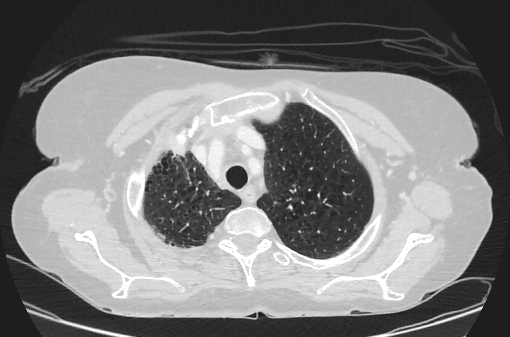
CT of the chest, contrast-enhanced, series of five axial images, cranial to caudal, lung window.
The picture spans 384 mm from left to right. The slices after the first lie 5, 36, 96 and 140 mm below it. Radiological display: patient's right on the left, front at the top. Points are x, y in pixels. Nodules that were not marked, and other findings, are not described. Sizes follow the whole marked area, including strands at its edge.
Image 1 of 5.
This slice shows a lesion of about 1.2 x 1.0 cm in the right upper lobe, anteriorly. It is larger on the slices below. Position: (179, 149).
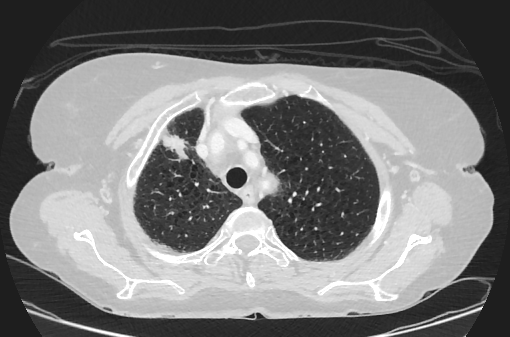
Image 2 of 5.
This slice shows a lesion of about 2.5 x 1.3 cm in the right upper lobe, anterior. Position: (175, 142).
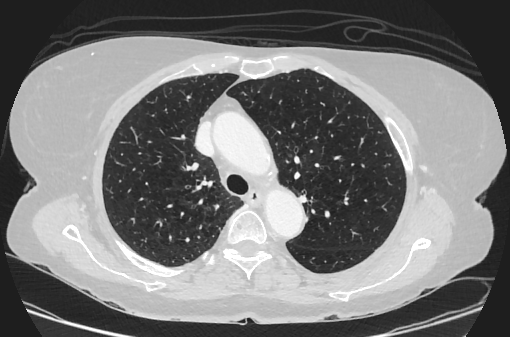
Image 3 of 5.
No marked nodule on this slice.
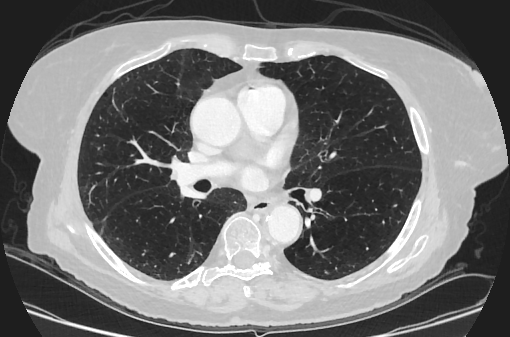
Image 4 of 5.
No marked nodule on this slice.
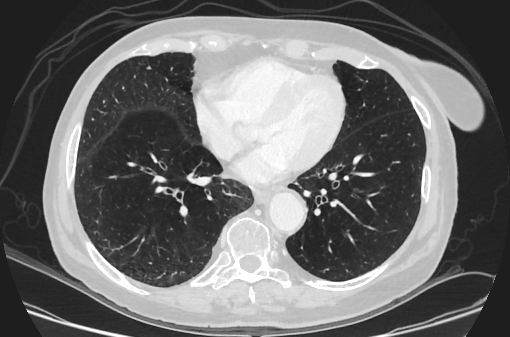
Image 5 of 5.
No marked nodule on this slice.
Summary: Lesion in the right upper lobe, up to 2.5 cm on these images.